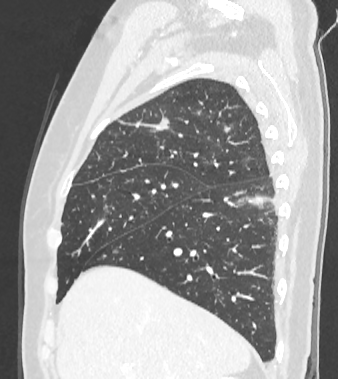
CT of the lungs, contrast-enhanced, sagittal reconstruction, lung window settings.
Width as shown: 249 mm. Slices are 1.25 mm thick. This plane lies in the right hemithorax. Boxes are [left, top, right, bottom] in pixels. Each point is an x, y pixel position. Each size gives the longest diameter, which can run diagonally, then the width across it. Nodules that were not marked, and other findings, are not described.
This plane shows two pulmonary nodules. (1) Solid lesion, 1.0 x 0.7 cm, in the right upper lobe, within [158, 119, 168, 128]. (2) 0.4 x 0.4 cm lung nodule in the right upper lung, posteriorly, at (227, 129).